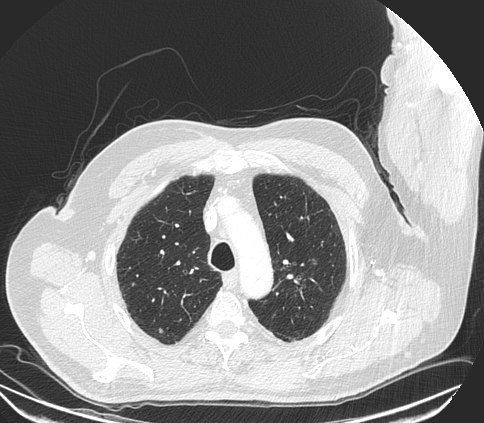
Thoracic CT, six axial slices from top to bottom, lung window (level -550, width 1400 HU).
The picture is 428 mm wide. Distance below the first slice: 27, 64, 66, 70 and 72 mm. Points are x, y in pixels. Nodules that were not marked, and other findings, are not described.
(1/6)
There is a nodule in the upper zone of the right lung, posteriorly, subpleural, measuring about 6 mm. Position: (161, 330).
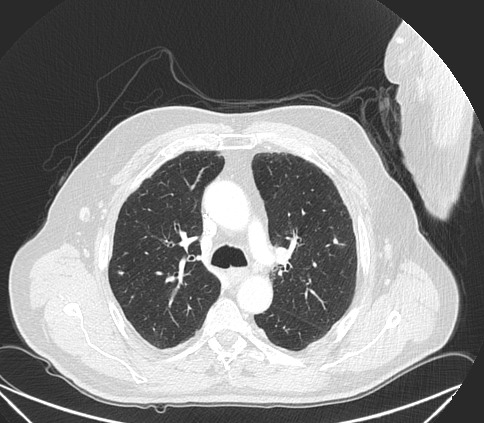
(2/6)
There are two pulmonary nodules on this slice. (1) Nodule, 7 by 5 mm, in the right upper lung, peripheral, at (121, 273). (2) Nodule, 6 mm, in the left lung, at (335, 241).
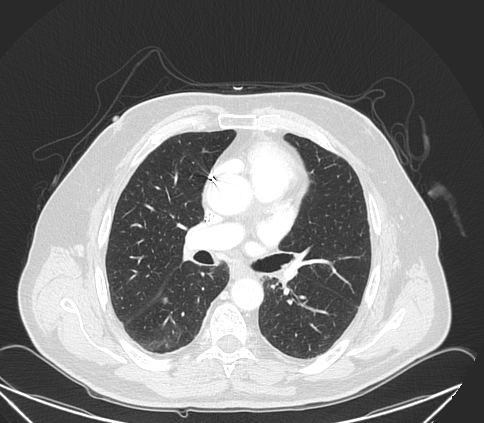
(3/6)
Solid nodule in the right mid zone, posteriorly, about 6 by 4 mm. Location on the image: (166, 301).
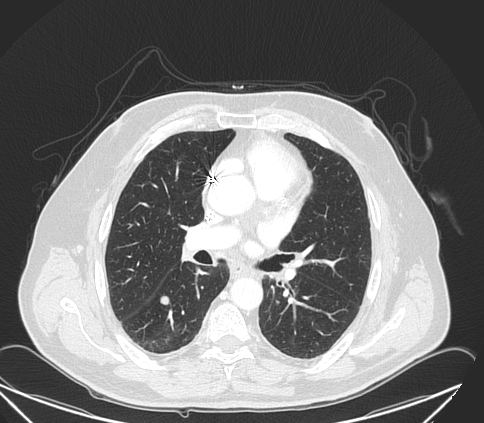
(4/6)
There is a solid nodule in the right mid zone, posteriorly, measuring about 10 by 9 mm. It lies at (165, 300).
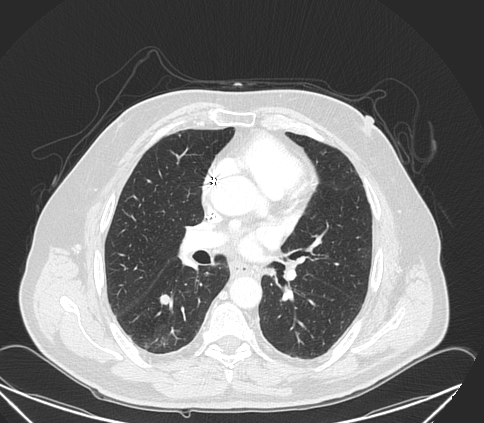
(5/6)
This slice shows a solid nodule of about 11 by 10 mm in the mid zone of the right lung, posterior, surrounded by aerated lung. It is of uniform soft-tissue density and hides the vessels within it. Position: (165, 300).
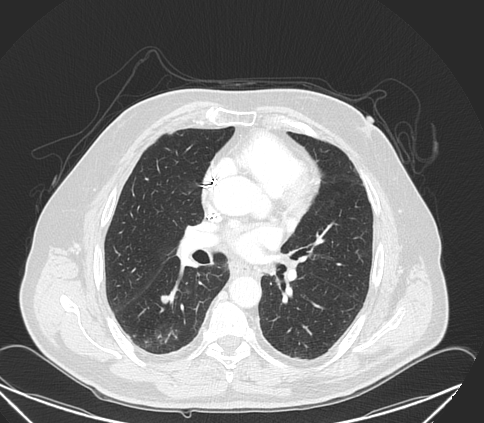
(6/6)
A solid nodule is seen in the mid zone of the right lung, posterior; it measures about 8 mm on this slice. It lies at (165, 299).
Impression: These slices show multiple nodules in both lungs.